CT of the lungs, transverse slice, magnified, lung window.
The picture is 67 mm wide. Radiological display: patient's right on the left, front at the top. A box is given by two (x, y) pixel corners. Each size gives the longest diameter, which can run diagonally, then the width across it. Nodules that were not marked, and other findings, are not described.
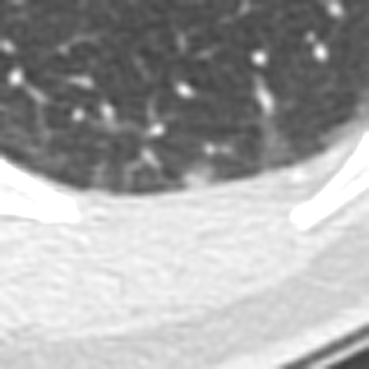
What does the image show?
Solid nodule in the lung, about 5 x 3 mm. It is larger on the slices below.
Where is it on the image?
Position: (189, 171)-(216, 183).